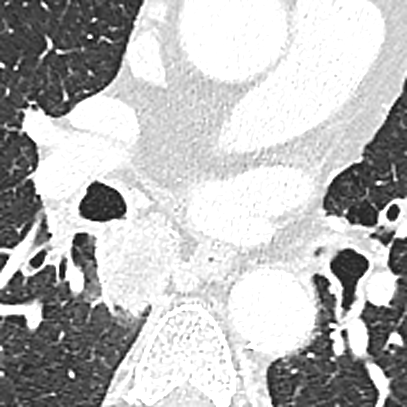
CT of the lungs, six magnified axial slices from top to bottom, lung window settings.
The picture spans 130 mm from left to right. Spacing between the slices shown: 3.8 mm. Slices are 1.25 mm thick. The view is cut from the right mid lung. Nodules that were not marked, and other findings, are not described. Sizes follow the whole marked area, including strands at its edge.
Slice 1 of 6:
Solid mass in the mid zone of the right lung, against the mediastinum or hilum, about 36 by 27 mm.
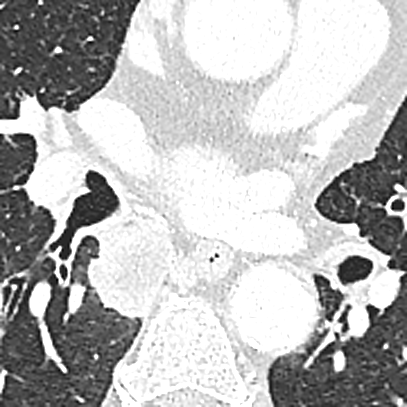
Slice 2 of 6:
A solid mass is seen in the right mid lung, abutting the mediastinal or hilar structures; it measures about 32 by 27 mm on this slice.
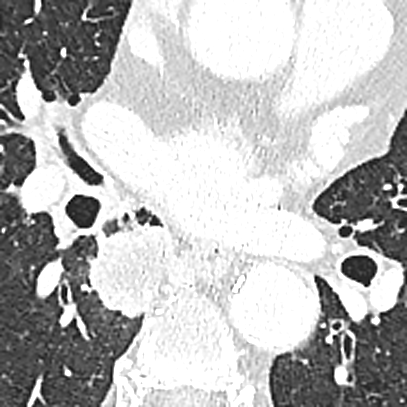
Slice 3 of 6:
Solid mass in the right mid zone, abutting the mediastinal or hilar structures, about 32 by 25 mm. It is of uniform soft-tissue density and hides the vessels within it.
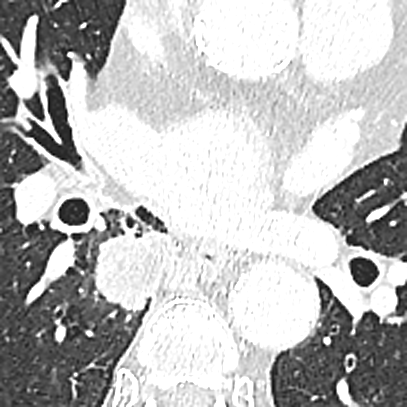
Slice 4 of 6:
This slice shows a solid mass of about 31 by 27 mm in the mid zone of the right lung, abutting the mediastinal or hilar structures.
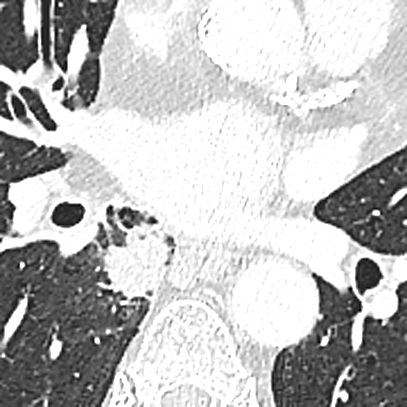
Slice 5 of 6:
This slice shows a solid mass of about 26 by 20 mm in the right mid lung.
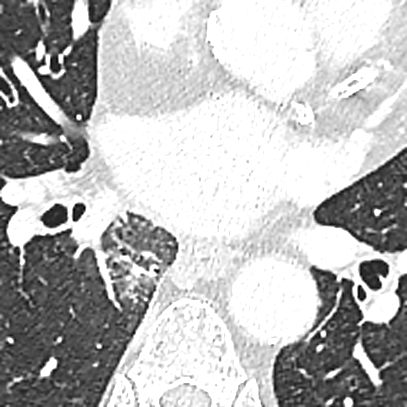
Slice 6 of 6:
Solid mass in the mid zone of the right lung, about 15 by 14 mm.
Impression: Solid mass in the mid zone of the right lung, up to 36 mm on these images.